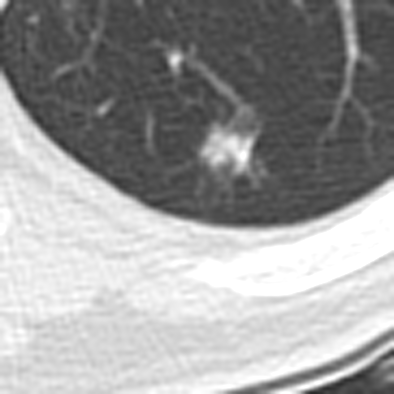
Thoracic CT, enlarged transverse slice, lung window.
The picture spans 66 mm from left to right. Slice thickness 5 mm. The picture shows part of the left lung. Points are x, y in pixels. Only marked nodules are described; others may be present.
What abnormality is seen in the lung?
Nodule in the left lung, peripheral, about 1.0 x 1.0 cm.
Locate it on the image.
Location on the image: (231, 150).